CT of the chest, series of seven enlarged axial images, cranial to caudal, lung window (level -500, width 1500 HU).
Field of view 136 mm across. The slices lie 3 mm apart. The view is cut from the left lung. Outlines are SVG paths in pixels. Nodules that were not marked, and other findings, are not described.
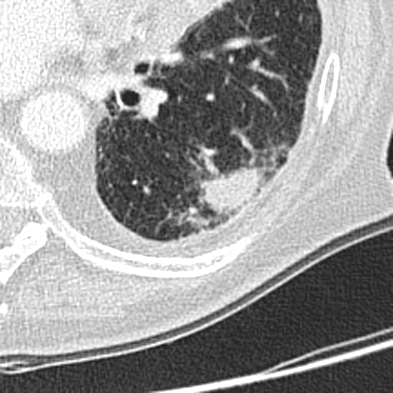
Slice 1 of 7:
A solid lung nodule is seen in the left lung; it measures about 20 x 13 mm on this slice. Outline: M255 169H239L230 178L210 182L206 186V195L213 206H226L233 210L244 203L257 188Z.
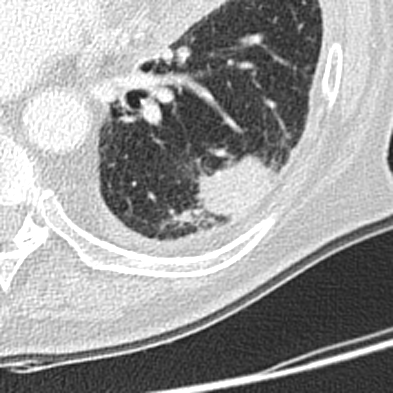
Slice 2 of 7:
The lung nodule measures about 30 x 18 mm here. Outline: M279 173L256 157L249 158L230 171L219 169L202 177V189L197 196L204 201L206 210L218 217L236 214L254 206L260 194L271 191L279 180Z.
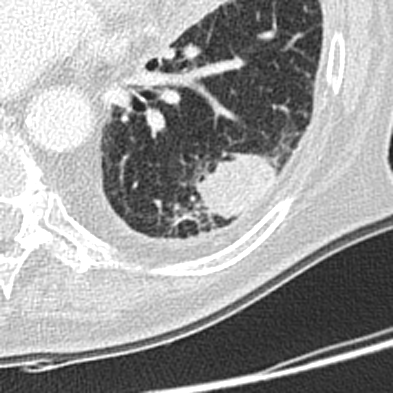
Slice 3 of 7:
At this level it is about 28 x 20 mm. Its outline runs through M259 157L244 156L224 162L215 173L204 177L197 186V192L205 196L210 212H217L226 219L263 197L272 182L274 172Z.
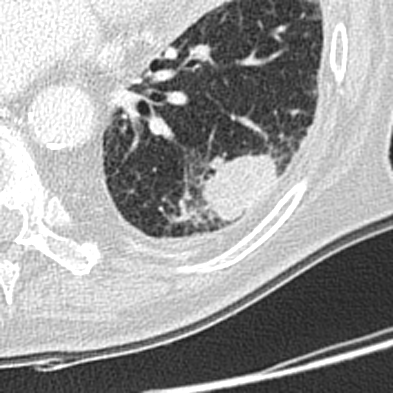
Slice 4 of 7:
It measures about 27 x 17 mm on this slice. It is dense throughout, with no ground-glass part. Its outline runs through M269 159L241 158L217 171L206 191V201L212 211L226 221H233L246 205L274 186V165Z.
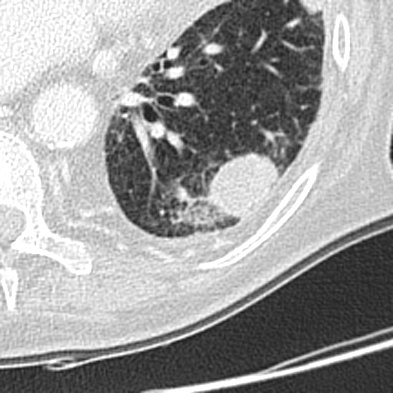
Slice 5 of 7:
At this level it is about 26 x 19 mm. Outline: M271 161L259 155H251L222 166L213 181V191L209 198L232 214H242L253 205L262 203L277 179V171Z.
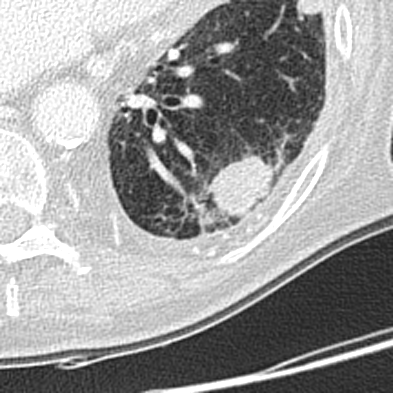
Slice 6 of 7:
It measures about 23 x 17 mm on this slice. Its outline runs through M258 158H250L218 174V181L209 191L214 194L215 203L220 208L228 207L232 214H238L270 193L272 170Z.
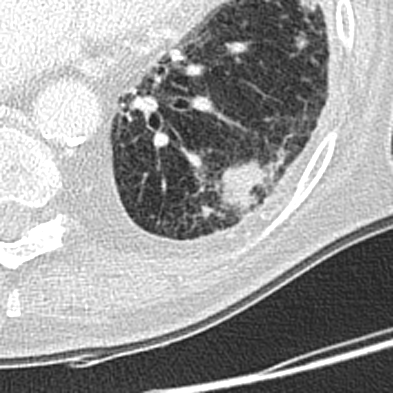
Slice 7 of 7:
About 18 x 15 mm here. Outline: M258 160H252L241 169H228L222 175L224 192L230 203L239 201L242 206L254 203L250 190L263 178V170Z.
Summary: Solid lung nodule in the left lung, up to 30 mm on these images.